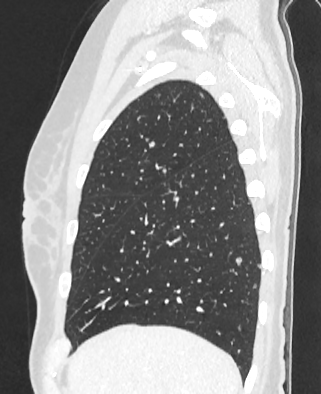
Chest CT, contrast-enhanced, sagittal reconstruction, lung window settings.
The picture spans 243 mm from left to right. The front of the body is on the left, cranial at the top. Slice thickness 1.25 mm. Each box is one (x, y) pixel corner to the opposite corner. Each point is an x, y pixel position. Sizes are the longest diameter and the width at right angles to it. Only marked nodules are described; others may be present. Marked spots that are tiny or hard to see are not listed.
This plane shows at least three nodules. (1) 0.6 x 0.6 cm nodule, within (149, 140) to (155, 147). (2) 0.4 x 0.4 cm nodule in the mid lung, at (164, 169). (3) Nodule, 0.6 x 0.5 cm, in the lower lung, posterior, within (236, 257) to (242, 263).